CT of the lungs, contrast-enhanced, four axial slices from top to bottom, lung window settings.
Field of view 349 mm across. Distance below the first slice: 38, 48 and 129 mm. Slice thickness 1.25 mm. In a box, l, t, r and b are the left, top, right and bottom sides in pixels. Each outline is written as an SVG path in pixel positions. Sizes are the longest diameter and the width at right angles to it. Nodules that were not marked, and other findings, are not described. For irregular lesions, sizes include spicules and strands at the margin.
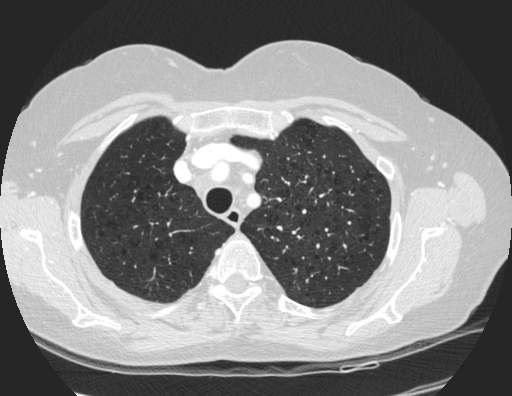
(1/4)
No marked nodule on this slice.
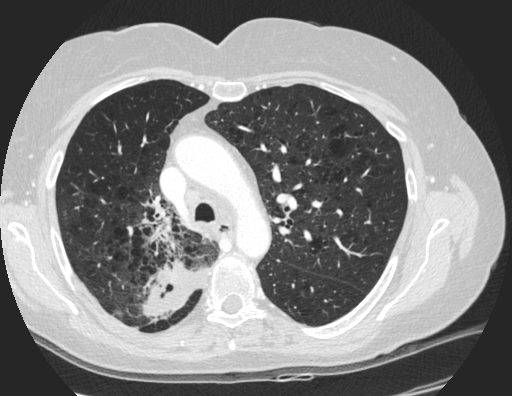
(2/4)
There is a solid mass in the right lung, posteriorly, measuring about 5.2 x 3.0 cm. Its outline runs through M207 270L186 271L178 260L173 262L171 270L164 267L157 279L163 286L153 289L146 314L160 316L171 309L174 313L193 289L206 287Z.
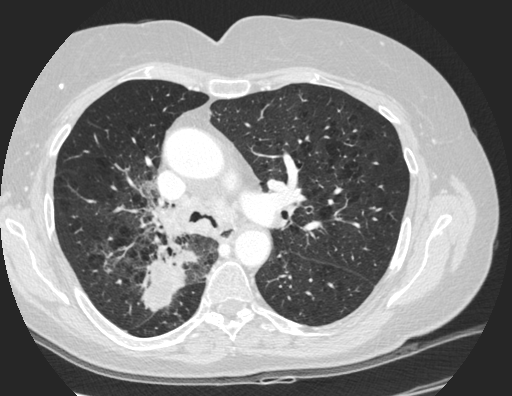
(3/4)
This slice shows a solid mass of about 5.0 x 3.1 cm in the right lung, posterior. Position: l=142, t=240, r=196, b=310.
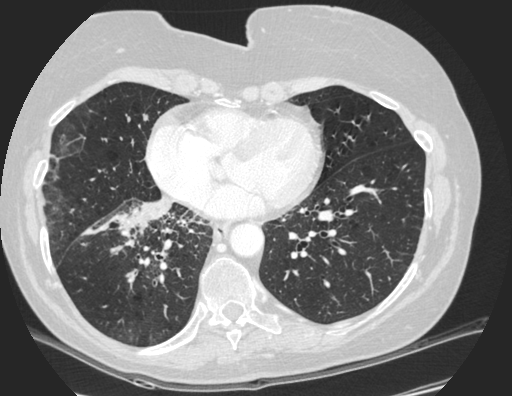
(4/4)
No nodule is marked on this slice.
Summary: Solid mass in the right lung, up to 5.2 cm on these images.